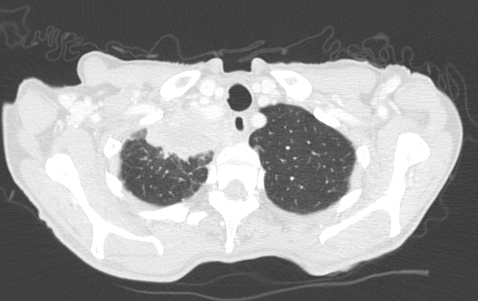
Chest CT, six axial slices from top to bottom, lung window.
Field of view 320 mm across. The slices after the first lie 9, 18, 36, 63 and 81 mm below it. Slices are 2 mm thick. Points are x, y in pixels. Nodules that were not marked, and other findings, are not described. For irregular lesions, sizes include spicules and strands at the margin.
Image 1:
There is a solid lung mass in the right upper lobe, measuring about 57 x 36 mm. It is larger on the slices below. Location on the image: (186, 133).
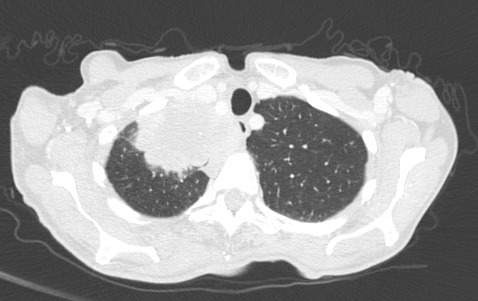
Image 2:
At this level it is about 74 x 55 mm. It lies at (184, 135).
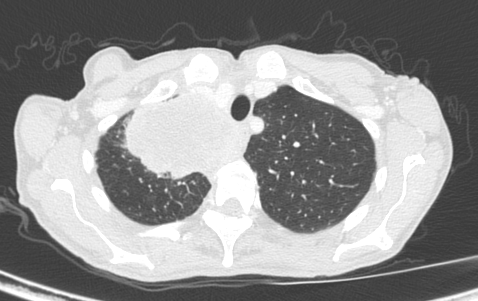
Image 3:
The lung mass measures about 80 x 63 mm here. Location on the image: (190, 134).
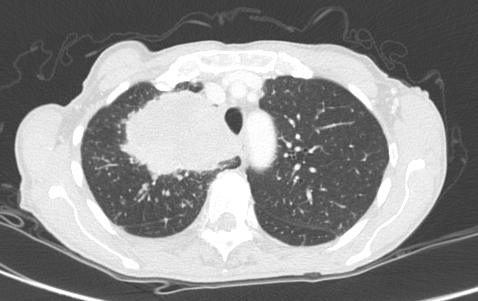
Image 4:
At this level it is about 80 x 57 mm. It is dense throughout, with no ground-glass part. It lies at (183, 131).
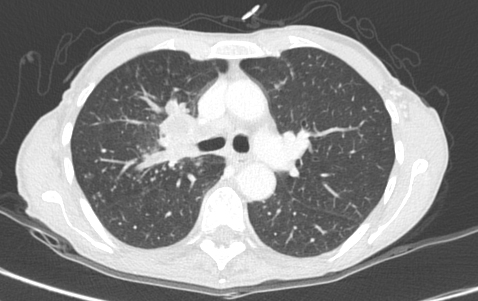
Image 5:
The lung mass measures about 47 x 32 mm here. It is larger on the slices above. Position: (179, 146).
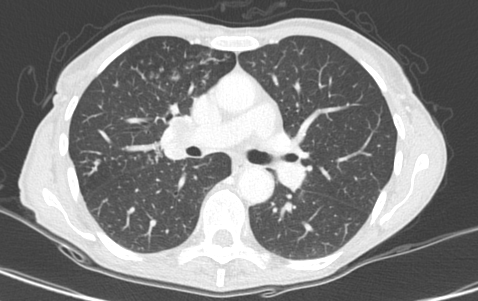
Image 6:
No nodule is recorded at this level.
Impression: Solid lung mass in the right upper lobe, up to 80 mm on these images.